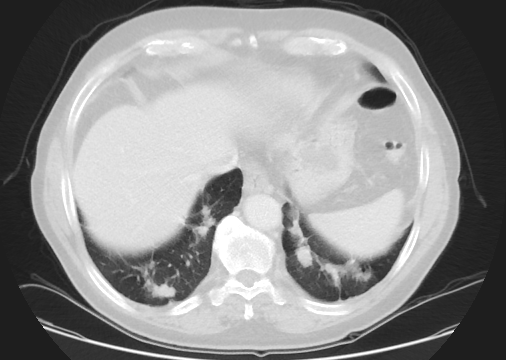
Thoracic CT, whole-chest slice followed by magnified views.
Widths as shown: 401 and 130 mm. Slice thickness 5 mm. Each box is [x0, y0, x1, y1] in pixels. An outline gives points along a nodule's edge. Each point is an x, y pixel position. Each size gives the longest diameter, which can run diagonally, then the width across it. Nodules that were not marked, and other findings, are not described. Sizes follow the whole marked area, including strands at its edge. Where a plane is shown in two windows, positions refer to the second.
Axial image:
At least four lesions are seen on this slice. (1) Solid nodule, 27 x 17 mm, in the right basal lung, posteriorly, within [145, 279, 176, 298]. (2) Irregular nodule or cluster of touching nodules, 25 x 16 mm, in the right basal lung, posterior, within [194, 207, 215, 238]. (3) Group of merging nodules or irregular mass, 48 x 16 mm, in the left basal lung, posterior, outline 293,210 289,215 292,226 287,229 297,239 297,246 294,250 300,264 304,268 307,268 310,265 311,256 314,255 309,243 299,228 299,212. (4) Irregular mass or group of merging nodules, 39 x 25 mm, in the left basal lung, posterior, within [324, 259, 372, 287].
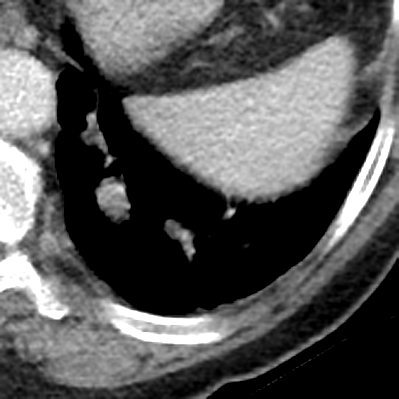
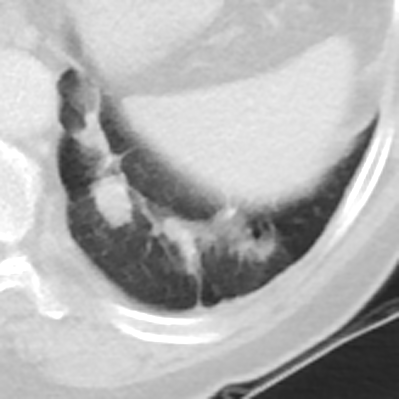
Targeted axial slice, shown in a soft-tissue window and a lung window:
This slice shows at least two lesions. (1) 48 x 16 mm irregular mass or group of merging nodules in the basal zone of the left lung, outline 86,88 75,102 83,126 72,136 95,159 95,175 89,187 102,219 113,230 120,230 128,222 131,200 137,197 125,168 101,132 101,93. (2) Group of merging nodules or irregular mass, 39 x 25 mm, in the left basal lung, within [161, 207, 279, 276].
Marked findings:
These slices show multiple lesions in both lungs.